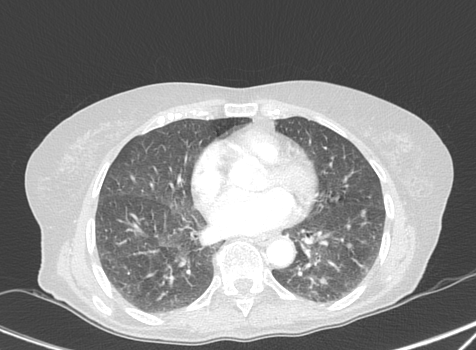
CT of the lungs, contrast-enhanced, six axial slices from top to bottom, lung window (level -600, width 1600 HU).
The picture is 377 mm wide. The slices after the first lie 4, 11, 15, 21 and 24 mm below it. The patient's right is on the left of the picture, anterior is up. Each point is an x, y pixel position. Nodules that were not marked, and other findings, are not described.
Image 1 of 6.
There are three pulmonary nodules on this slice. (1) Solid nodule, 6 mm, in the left lower lobe, posterior, at (323, 281). (2) Nodule, 4 mm, in the left lower lobe, surrounded by aerated lung, at (349, 246). (3) 6 by 4 mm nodule in the left lower lung, at (364, 212).
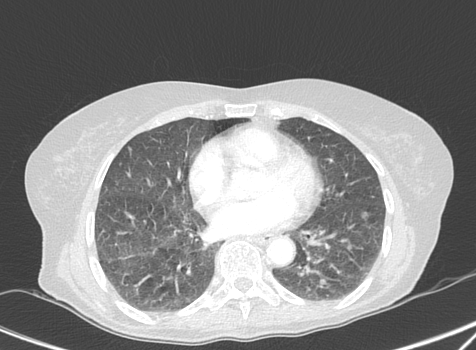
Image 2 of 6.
There are two pulmonary nodules on this slice. (1) 6 mm solid nodule in the left lower lobe, posteriorly, at (323, 282). (2) Nodule, 6 mm, in the lower zone of the left lung, at (365, 215).
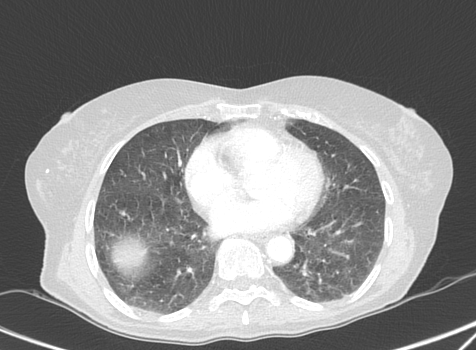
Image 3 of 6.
There is a nodule in the lower zone of the right lung, measuring about 4 mm. Location on the image: (204, 232).
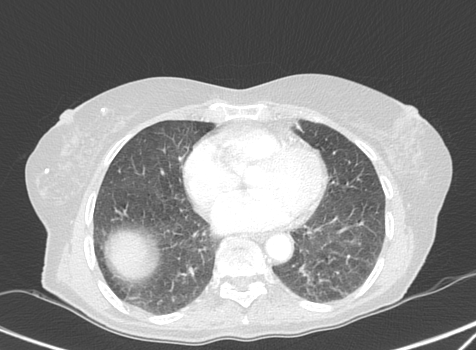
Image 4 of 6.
Nodule in the lower zone of the right lung, about 3 mm. Position: (204, 234).
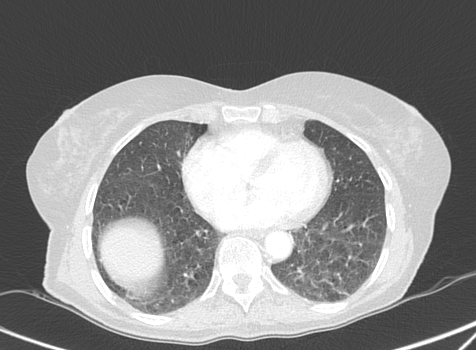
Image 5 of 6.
Nodule in the lower zone of the right lung, anteriorly, peripheral, about 4 by 2 mm. It lies about 5 mm from the chest wall pleura. Position: (140, 143).
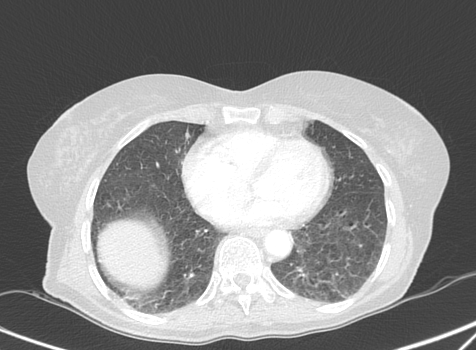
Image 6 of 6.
There is a nodule in the right lower lung, anteriorly, peripheral, measuring about 5 mm. It lies at (187, 135).
Impression: These slices show multiple nodules in both lungs.